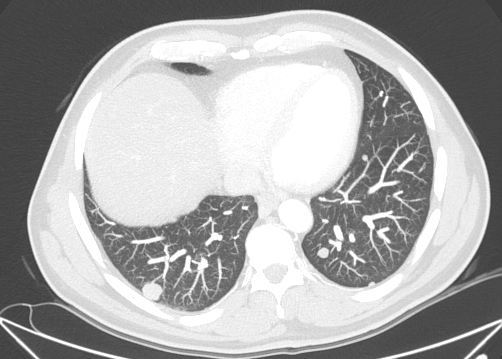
Chest CT, contrast-enhanced, axial MIP over 10 mm, lung window settings.
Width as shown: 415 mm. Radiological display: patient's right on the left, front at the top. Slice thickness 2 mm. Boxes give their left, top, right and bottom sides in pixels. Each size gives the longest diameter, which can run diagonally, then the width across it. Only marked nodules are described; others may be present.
On this image: This projection shows three pulmonary nodules. (1) Solid nodule, 18 by 16 mm, in the right lower lobe, posterior, within left=142, top=282, right=163, bottom=300. (2) Nodule, 11 by 10 mm, in the lower zone of the left lung, posterior, within left=317, top=247, right=329, bottom=258. (3) 7 by 5 mm nodule in the lower zone of the left lung, within left=362, top=154, right=368, bottom=162.
Impression: Three pulmonary nodules in both lungs, the largest 18 mm on this projection.